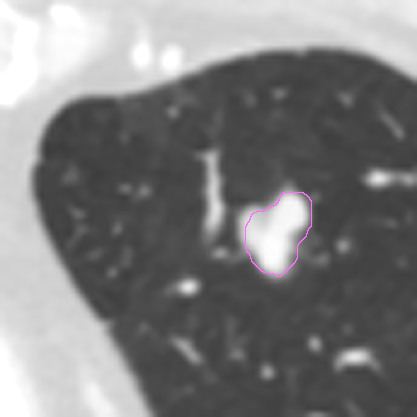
Thoracic CT, targeted axial image, lung window (level -550, width 1400 HU).
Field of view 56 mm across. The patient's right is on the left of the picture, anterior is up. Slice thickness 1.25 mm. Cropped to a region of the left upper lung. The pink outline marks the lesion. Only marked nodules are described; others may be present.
On this image: A solid nodule is seen in the left upper zone, away from the chest wall; it measures about 12 x 8 mm on this slice. It is of uniform soft-tissue density and hides the vessels within it.